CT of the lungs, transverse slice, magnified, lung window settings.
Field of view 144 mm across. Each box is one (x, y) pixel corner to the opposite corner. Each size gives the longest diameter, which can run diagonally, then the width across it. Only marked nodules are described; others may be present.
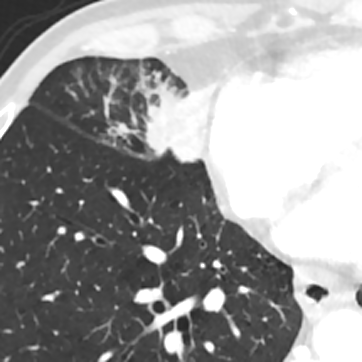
{"findings": "There is a solid lesion in the lung, measuring about 35 x 26 mm. It is larger on the slices above.", "position": "(150, 84) to (214, 159)."}